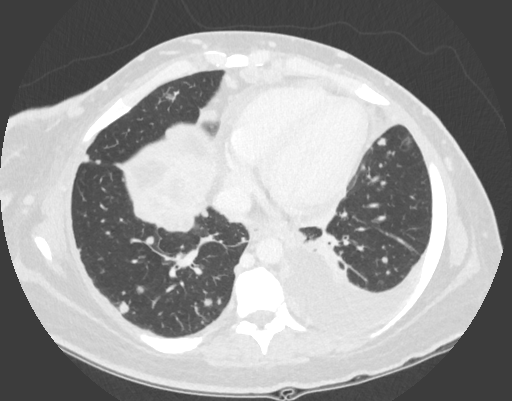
CT of the chest with intravenous contrast, transverse slice, lung window settings.
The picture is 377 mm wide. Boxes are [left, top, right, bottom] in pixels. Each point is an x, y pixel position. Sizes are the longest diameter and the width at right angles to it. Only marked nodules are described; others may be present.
Findings: There are ten pulmonary nodules on this slice. (1) 0.6 x 0.5 cm lung nodule in the lower zone of the right lung, abutting the pleura, within [83, 155, 89, 161]. (2) Lung nodule, 0.5 x 0.4 cm, in the right lower zone, close to the pleura, within [94, 160, 100, 164]. (3) Lung nodule, 1.1 x 0.7 cm, in the right lower zone, posteriorly, in contact with the chest wall pleura, within [119, 300, 128, 314]. (4) 0.7 x 0.6 cm lung nodule in the right lower lung, posteriorly, surrounded by aerated lung, within [135, 286, 143, 294]. (5) 0.7 x 0.5 cm lung nodule in the right lower lung, within [144, 239, 153, 246]. (6) 0.7 x 0.6 cm lung nodule in the right lower zone, posteriorly, within [203, 299, 211, 306]. (7) 0.7 x 0.4 cm lung nodule in the right lower lung, posterior, within [216, 297, 222, 305]. (8) 0.8 x 0.6 cm lung nodule in the left lower zone, anteriorly, within [377, 137, 386, 146]. (9) Lung nodule, 0.6 x 0.5 cm, in the lower zone of the left lung, posteriorly, away from the chest wall, within [381, 255, 388, 263]. (10) 0.4 x 0.2 cm lung nodule in the left lower lung, posterior, at (388, 274).
Impression: Multiple pulmonary nodules in both lungs, up to 1.1 cm here.